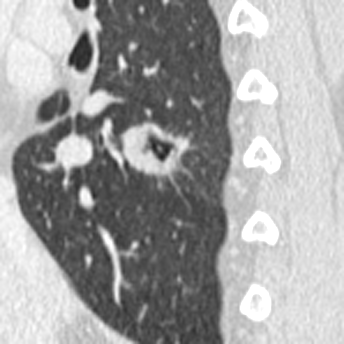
CT of the lungs, targeted sagittal reformat, lung window settings.
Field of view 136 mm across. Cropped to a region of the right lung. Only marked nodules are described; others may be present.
There is a solid nodule in the right lung, measuring about 28 x 21 mm.